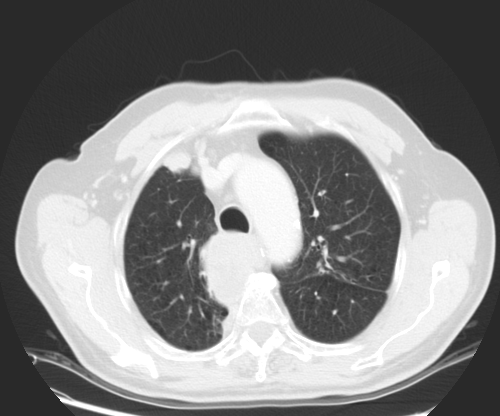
Thoracic CT, contrast-enhanced, transverse slice, lung window (level -550, width 1400 HU).
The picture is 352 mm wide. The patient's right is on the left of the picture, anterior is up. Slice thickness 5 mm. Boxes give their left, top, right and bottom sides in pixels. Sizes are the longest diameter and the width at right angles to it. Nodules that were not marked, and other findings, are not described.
Two lesions are seen on this slice. (1) Solid lesion, 27 x 17 mm, in the upper zone of the right lung, anteriorly, within left=164, top=150, right=199, bottom=176. (2) 74 x 45 mm solid mass in the right upper zone, against the mediastinum or hilum, within left=200, top=232, right=263, bottom=336.